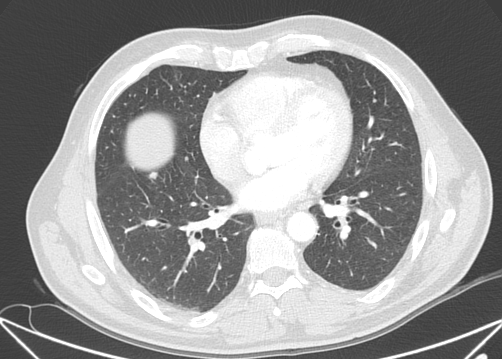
CT of the lungs with intravenous contrast, transverse slice, lung window.
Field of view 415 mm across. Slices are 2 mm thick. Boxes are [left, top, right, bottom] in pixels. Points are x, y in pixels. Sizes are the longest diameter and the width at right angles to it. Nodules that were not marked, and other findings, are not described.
Findings: Two nodules are seen on this slice. (1) Nodule, 8 by 6 mm, in the right lung, surrounded by aerated lung, within [149, 173, 158, 179]. (2) 4 mm nodule in the right lower lung, away from the chest wall, at (187, 158).
Conclusion: Two pulmonary nodules in the right lung, the largest 8 mm on this slice.